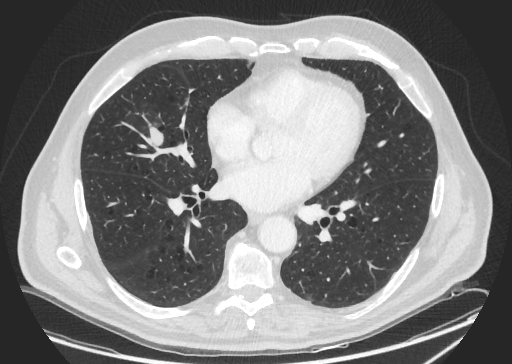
CT of the lungs, axial slice, lung window (level -500, width 1500 HU).
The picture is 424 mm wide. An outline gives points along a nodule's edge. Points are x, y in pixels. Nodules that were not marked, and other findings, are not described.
On this image: There is a solid nodule in the right lung, measuring about 1.7 x 1.4 cm. Outline: 151,127 149,129 151,137 148,139 155,145 158,146 163,142 163,134 154,127.